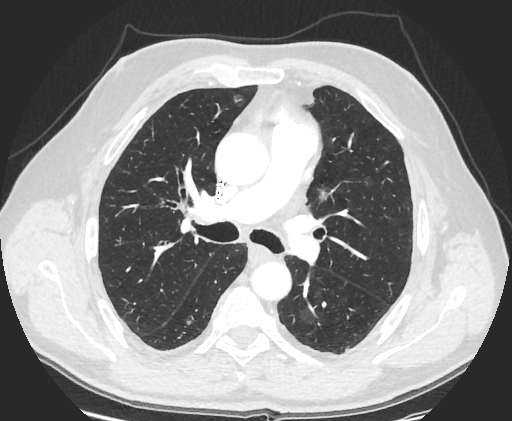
CT of the lungs with intravenous contrast, axial slice, lung window settings.
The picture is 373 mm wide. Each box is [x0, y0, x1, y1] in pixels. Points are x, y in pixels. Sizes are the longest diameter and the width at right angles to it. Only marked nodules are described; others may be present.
- Findings: There are two pulmonary nodules on this slice. (1) Pulmonary nodule, 0.4 x 0.3 cm, in the right mid zone, posteriorly, at (189, 323). (2) Subsolid pulmonary nodule, 0.8 x 0.6 cm, in the left mid lung, within [320, 191, 327, 200].
- Impression: Two pulmonary nodules, one in each lung, the largest 0.8 cm on this slice.